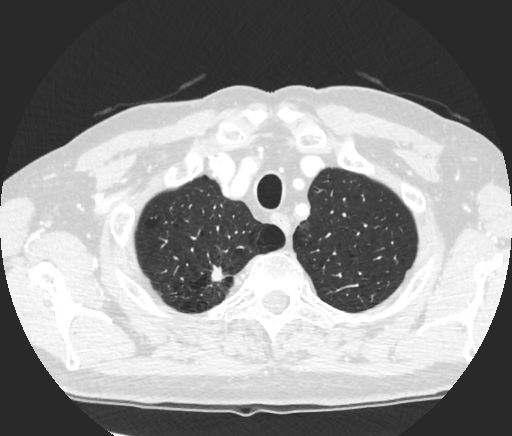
CT of the lungs, contrast-enhanced, axial image, lung window (level -550, width 1400 HU).
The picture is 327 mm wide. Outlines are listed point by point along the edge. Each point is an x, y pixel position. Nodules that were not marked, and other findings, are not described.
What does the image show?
This slice shows a solid nodule of about 12 x 9 mm in the right apical lung, posterior.
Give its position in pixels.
Its outline runs through 213,265 211,278 213,281 220,282 225,277 221,272 221,267.